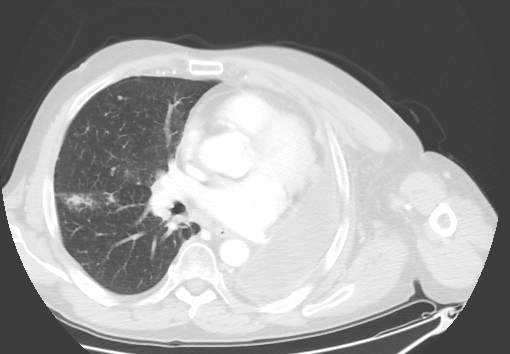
CT of the chest, axial slice, lung window (level -600, width 1600 HU).
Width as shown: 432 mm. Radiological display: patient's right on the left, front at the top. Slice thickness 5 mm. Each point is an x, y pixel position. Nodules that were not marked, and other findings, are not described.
FINDINGS: A nodule is seen in the right lung, anterior; it measures about 5 x 3 mm on this slice. It lies at (120, 98).
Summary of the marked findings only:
Right lung: nodule, mean diameter 4 mm.